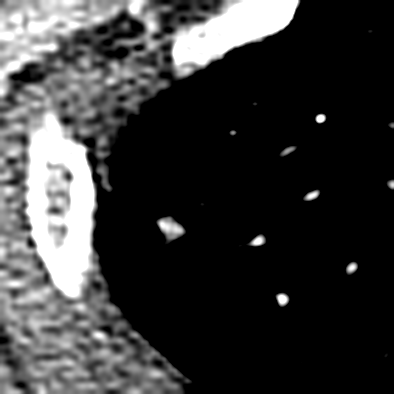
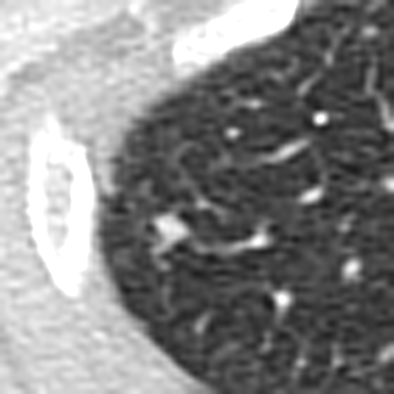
CT of the chest, several views of one nodule.
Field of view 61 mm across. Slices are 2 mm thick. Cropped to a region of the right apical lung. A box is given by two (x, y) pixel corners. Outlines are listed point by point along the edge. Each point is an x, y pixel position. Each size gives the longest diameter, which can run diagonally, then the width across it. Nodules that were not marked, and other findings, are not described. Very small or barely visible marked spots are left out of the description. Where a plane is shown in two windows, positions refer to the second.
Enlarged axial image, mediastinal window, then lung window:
This slice shows a nodule of about 7 mm in the right apical lung, subpleural. Distance to the pleura is about 7 mm. Its edge follows (153, 216) (159, 251) (171, 256) (194, 241) (195, 232) (170, 214).
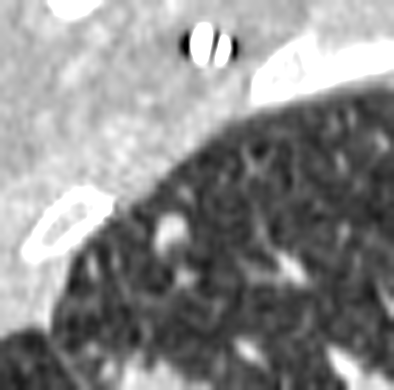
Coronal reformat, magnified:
Nodule in the apical zone of the right lung, about 6 mm. Outline: (166, 209) (153, 226) (154, 237) (186, 239) (188, 215) (180, 208).
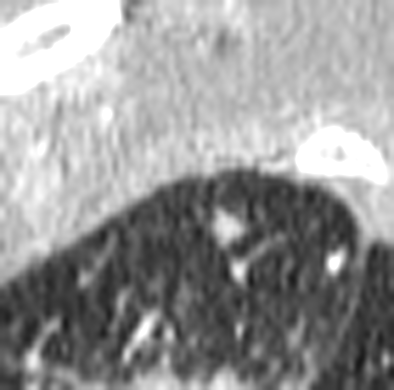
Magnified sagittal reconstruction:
This plane shows a nodule of about 7 by 5 mm in the right apical lung. Position: (214, 208)-(252, 239).
IMPRESSION: Nodule in the apical zone of the right lung. It has a volume of about 110 mm³ and a craniocaudal extent of 5 mm.